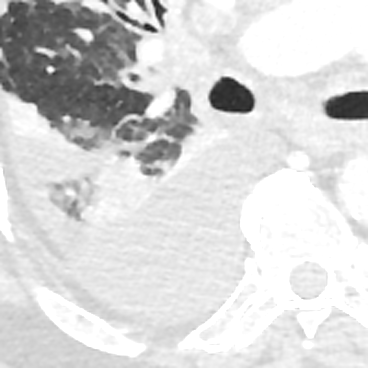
Chest CT, five magnified axial slices from top to bottom, lung window settings.
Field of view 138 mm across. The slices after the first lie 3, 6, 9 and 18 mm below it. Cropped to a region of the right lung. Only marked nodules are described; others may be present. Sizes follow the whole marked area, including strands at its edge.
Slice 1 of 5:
There is a solid lung mass in the right lung, measuring about 2.5 x 2.1 cm.
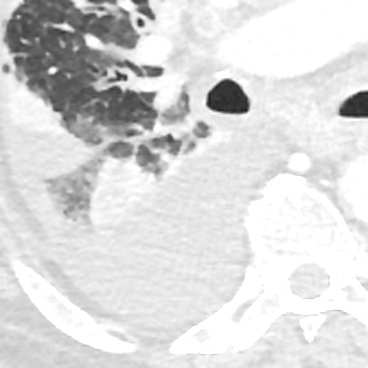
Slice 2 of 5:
About 3.1 x 2.2 cm here.
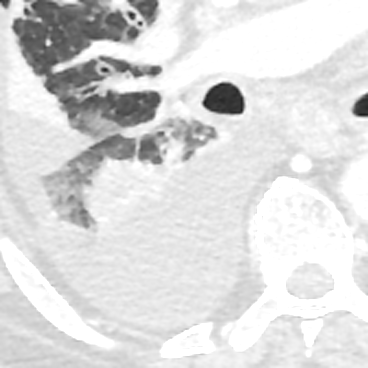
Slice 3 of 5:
At this level it is about 3.5 x 2.3 cm. It is of uniform soft-tissue density and hides the vessels within it.
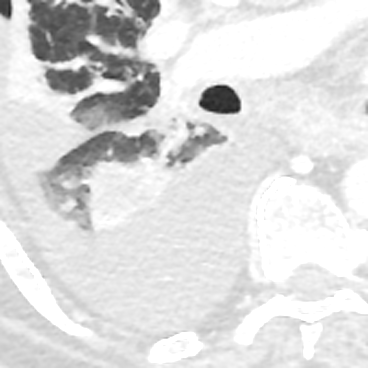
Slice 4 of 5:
At this level it is about 3.8 x 2.6 cm.
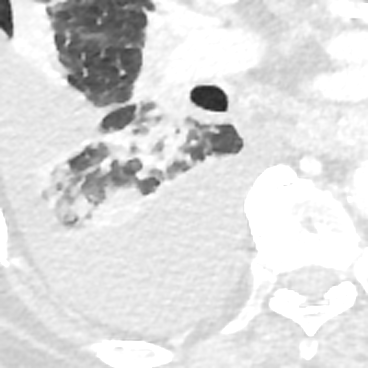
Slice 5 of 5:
The lung mass measures about 2.2 x 1.4 cm here. It is larger on the slices above.
Summary: Solid lung mass in the right lung, up to 3.8 cm on these images.